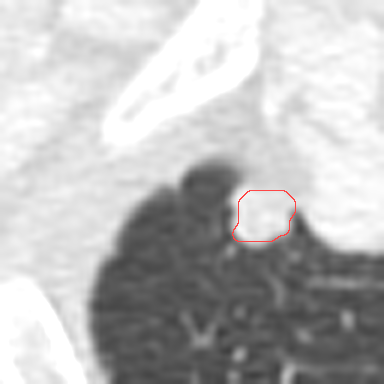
CT of the chest, axial slice, magnified, lung window (level -600, width 1600 HU).
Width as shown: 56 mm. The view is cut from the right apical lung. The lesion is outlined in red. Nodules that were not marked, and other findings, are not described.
- Findings: This slice shows a solid lung nodule of about 10 by 8 mm in the apical zone of the right lung, against the mediastinum or hilum.